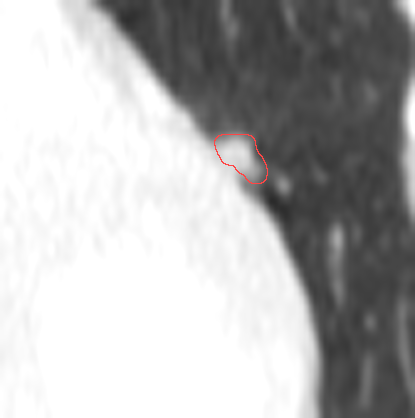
CT of the chest, targeted coronal reformat, lung window settings.
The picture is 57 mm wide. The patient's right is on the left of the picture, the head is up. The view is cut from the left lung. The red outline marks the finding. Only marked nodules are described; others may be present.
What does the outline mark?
Nodule in the left lung, about 8 by 5 mm.